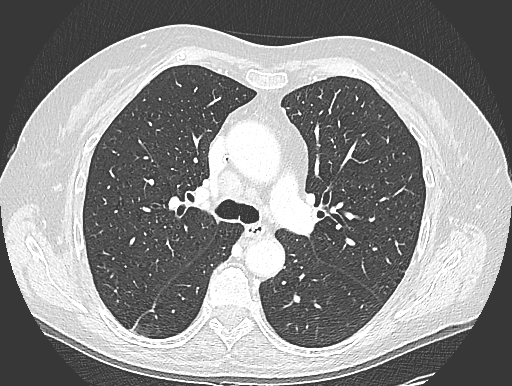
Chest CT with intravenous contrast, five axial slices from top to bottom, lung window (level -600, width 1500 HU).
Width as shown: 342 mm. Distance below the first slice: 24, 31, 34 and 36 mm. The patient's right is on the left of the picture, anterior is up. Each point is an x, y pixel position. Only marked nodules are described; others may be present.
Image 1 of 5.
No nodule is recorded at this level.
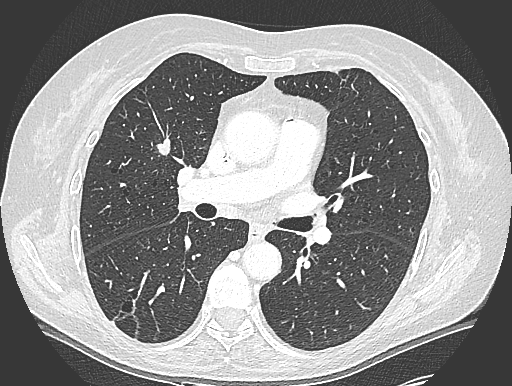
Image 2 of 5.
There is a solid nodule in the right mid zone, measuring about 11 by 10 mm. It lies at (164, 149).
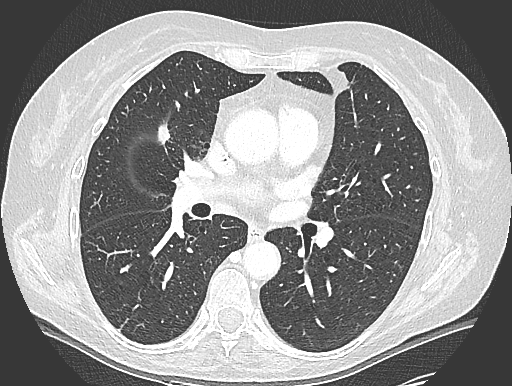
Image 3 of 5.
It measures about 16 by 9 mm on this slice. Position: (163, 132).
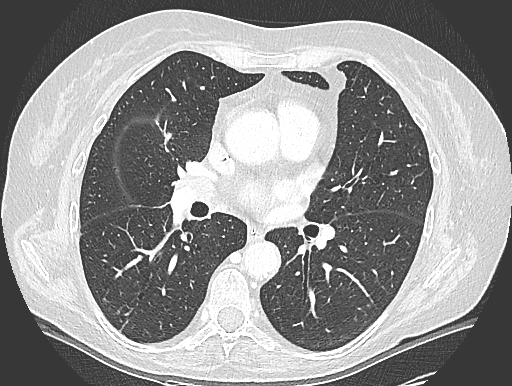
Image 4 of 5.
About 8 by 5 mm here. Location on the image: (167, 136).
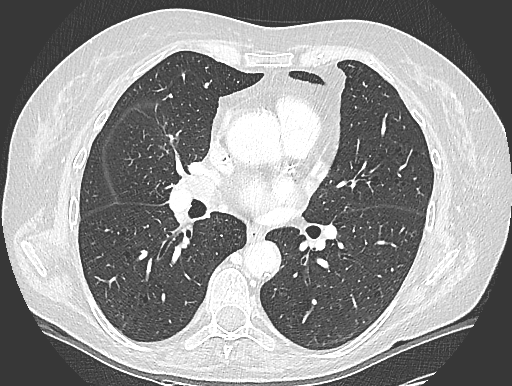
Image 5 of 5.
It measures about 6 by 4 mm on this slice. Position: (172, 138).
IMPRESSION: Solid nodule in the mid zone of the right lung, up to 16 mm on these images.